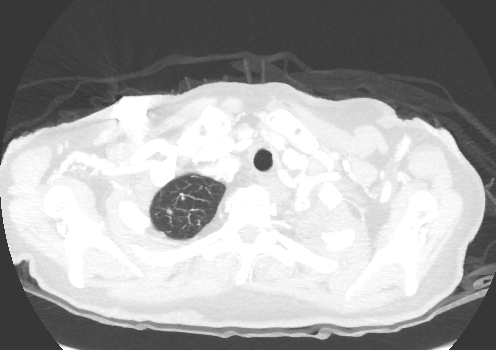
Thoracic CT with intravenous contrast, axial MIP over 9 mm, lung window settings.
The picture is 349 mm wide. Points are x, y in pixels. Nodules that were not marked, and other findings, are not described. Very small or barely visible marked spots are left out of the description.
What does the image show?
There is a nodule in the right lung, measuring about 5 mm.
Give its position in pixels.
It lies at (169, 211).